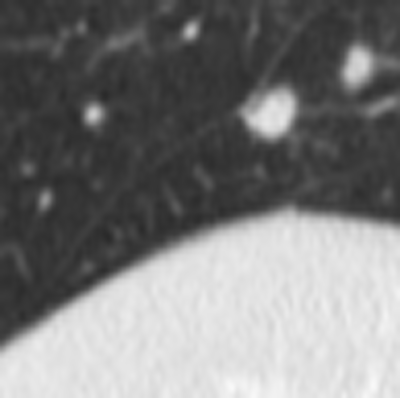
CT of the chest, enlarged sagittal reformatted image, lung window settings.
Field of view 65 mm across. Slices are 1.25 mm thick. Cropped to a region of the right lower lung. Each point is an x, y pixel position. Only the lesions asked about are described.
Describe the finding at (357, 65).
Nodule in the right lung, about 0.8 x 0.7 cm.
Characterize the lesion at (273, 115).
Solid nodule in the lower zone of the right lung, about 0.9 x 0.8 cm.